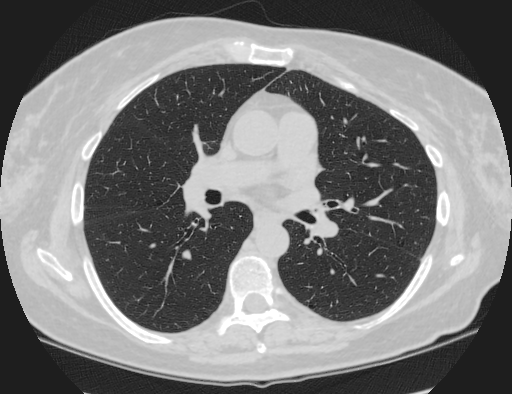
Thoracic CT, non-contrast, series of seven axial images, cranial to caudal, lung window settings.
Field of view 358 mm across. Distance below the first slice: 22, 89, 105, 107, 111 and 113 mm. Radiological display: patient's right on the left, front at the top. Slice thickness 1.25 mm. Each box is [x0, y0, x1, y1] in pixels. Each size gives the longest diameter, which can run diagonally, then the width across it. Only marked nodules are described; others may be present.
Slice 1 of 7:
No marked nodule on this slice.
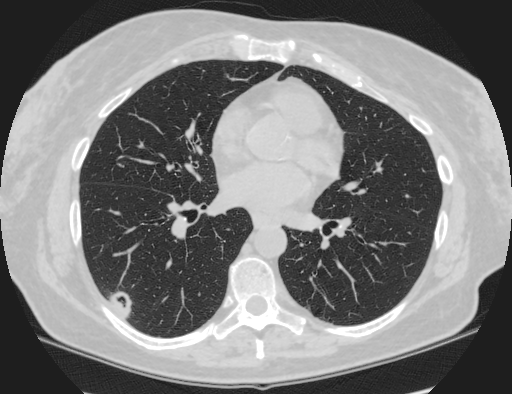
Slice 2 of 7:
There is a solid nodule in the right lung, posteriorly, abutting the pleura, measuring about 21 x 15 mm. It lies within [107, 291, 131, 318].
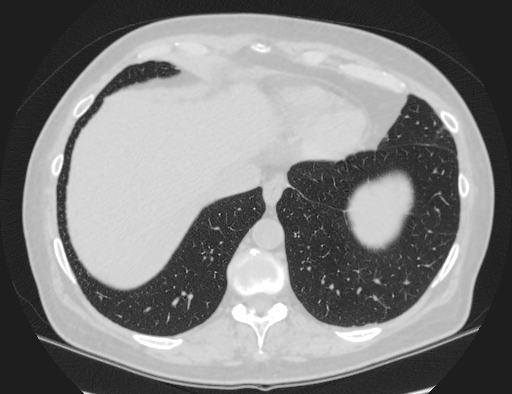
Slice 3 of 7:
No marked nodule on this slice.
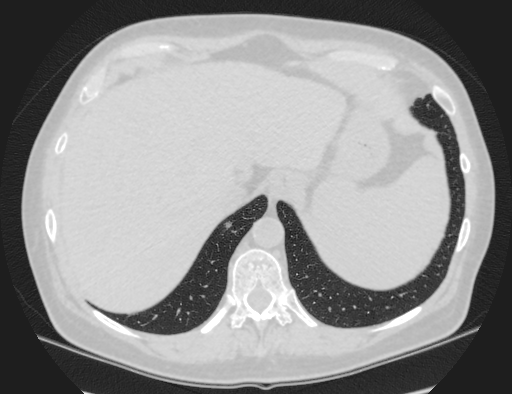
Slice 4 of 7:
There is a solid nodule in the right lower lung, measuring about 6 x 4 mm. This slice passes near its upper edge. Location on the image: [226, 222, 232, 230].
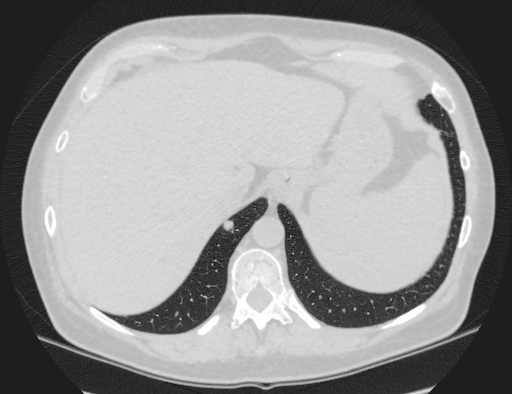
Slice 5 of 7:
There is a solid nodule in the lower zone of the right lung, measuring about 7 mm. It is of uniform soft-tissue density and hides the vessels within it. Location on the image: [224, 221, 233, 230].
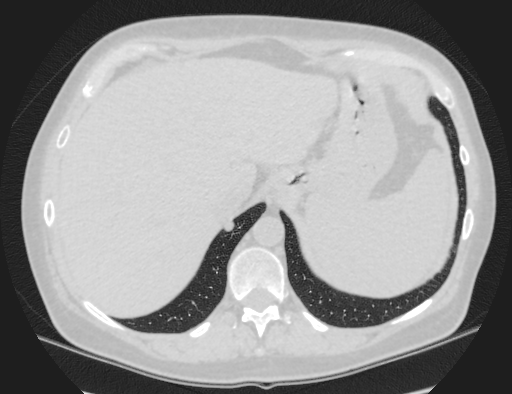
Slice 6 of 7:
There is an ovoid solid nodule in the lower zone of the right lung, measuring about 9 x 6 mm. Its bounding box is [224, 222, 234, 232].
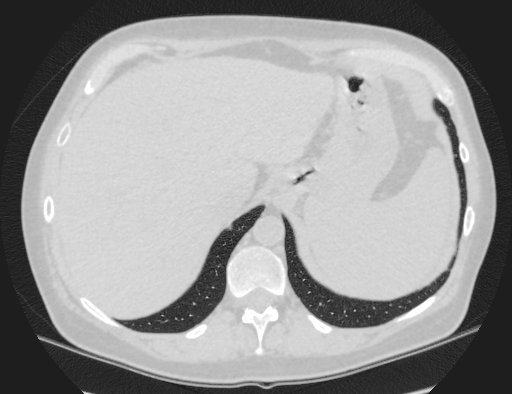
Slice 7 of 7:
Solid nodule in the lower zone of the right lung, about 6 x 4 mm. This slice passes near its lower edge. Its bounding box is [227, 223, 233, 231].
Impression: Two nodules are seen on these slices in the right lung.